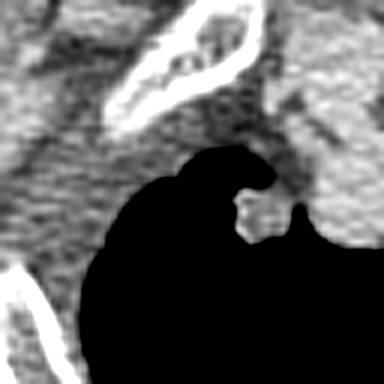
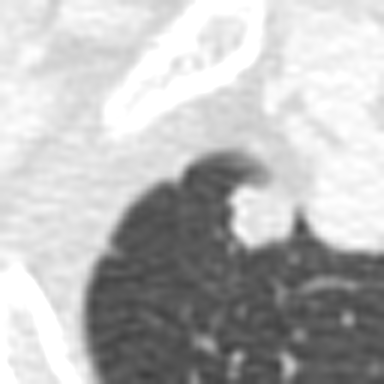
Chest CT, one pulmonary nodule in several planes.
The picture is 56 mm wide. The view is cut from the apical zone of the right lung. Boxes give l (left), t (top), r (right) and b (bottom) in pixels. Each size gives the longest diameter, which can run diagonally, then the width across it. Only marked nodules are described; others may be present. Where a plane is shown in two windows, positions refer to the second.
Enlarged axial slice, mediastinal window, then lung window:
There is a solid pulmonary nodule in the right apical lung, against the mediastinum or hilum, measuring about 9 mm. Location on the image: l=234, t=192, r=293, b=245.
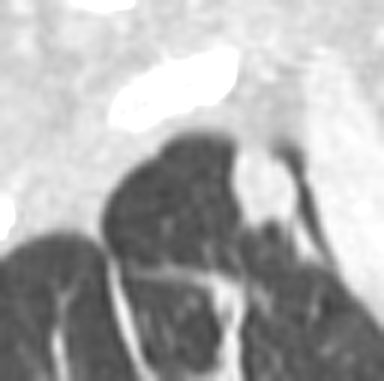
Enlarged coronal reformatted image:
An ovoid solid pulmonary nodule is seen in the right apical zone; it measures about 11 x 8 mm on this plane. Its bounding box is l=241, t=156, r=298, b=217.
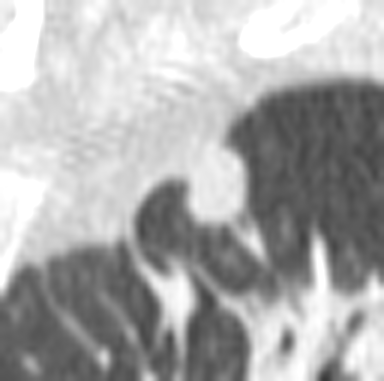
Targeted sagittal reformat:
There is a solid pulmonary nodule in the right apical zone, measuring about 10 x 9 mm. Location on the image: l=193, t=156, r=245, b=217.
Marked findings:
Solid pulmonary nodule in the apical zone of the right lung, up to 11 mm on these images.